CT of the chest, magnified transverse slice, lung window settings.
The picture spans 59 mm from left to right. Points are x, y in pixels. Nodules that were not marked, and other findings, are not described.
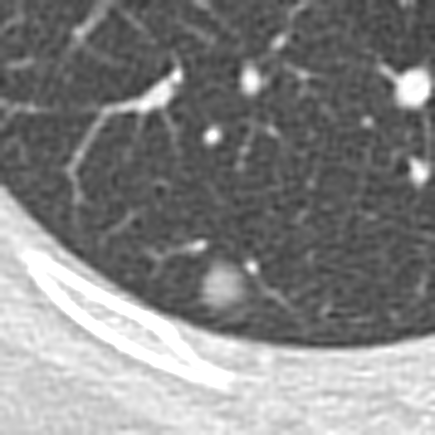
- Findings: This slice shows a solid nodule of about 0.7 x 0.6 cm in the lung. This slice passes near its lower edge.
- Position: (227, 288).